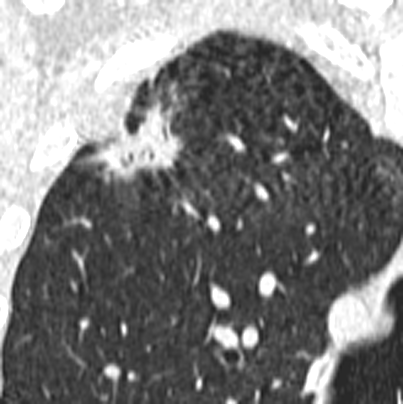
CT of the chest, magnified coronal reformatted image, lung window.
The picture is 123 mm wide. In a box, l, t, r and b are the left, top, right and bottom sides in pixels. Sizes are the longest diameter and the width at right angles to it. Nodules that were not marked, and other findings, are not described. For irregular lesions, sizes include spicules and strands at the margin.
There is a lobulated or irregular solid mass in the lung, measuring about 3.3 x 2.1 cm. Position: l=99, t=99, r=188, b=170.